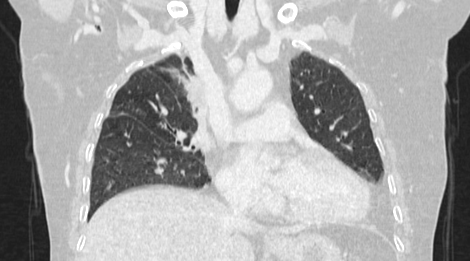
CT of the lungs, contrast-enhanced, coronal reconstruction, lung window.
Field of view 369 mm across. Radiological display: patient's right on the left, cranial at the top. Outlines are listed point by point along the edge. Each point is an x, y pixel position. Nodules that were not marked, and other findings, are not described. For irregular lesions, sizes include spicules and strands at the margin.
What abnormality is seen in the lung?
There is a solid mass in the right lung, measuring about 47 by 16 mm.
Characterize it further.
It is of uniform soft-tissue density and hides the vessels within it.
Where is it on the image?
Its edge follows (194, 76) (184, 80) (196, 111) (195, 117) (199, 125) (196, 135) (202, 135) (207, 129) (205, 124) (207, 107) (202, 98) (205, 87) (202, 85) (201, 79).